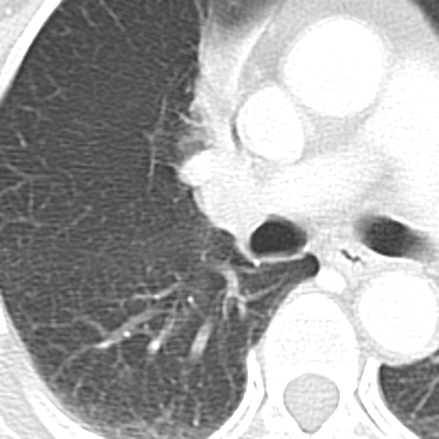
CT of the lungs, axial image, magnified, lung window (level -600, width 1600 HU).
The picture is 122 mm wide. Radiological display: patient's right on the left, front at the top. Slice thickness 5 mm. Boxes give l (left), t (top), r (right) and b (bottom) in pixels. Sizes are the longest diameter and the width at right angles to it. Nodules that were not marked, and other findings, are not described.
- Findings: A solid mass is seen in the lung; it measures about 1.9 x 1.5 cm on this slice.
- Position: Its bounding box is l=199, t=181, r=261, b=233.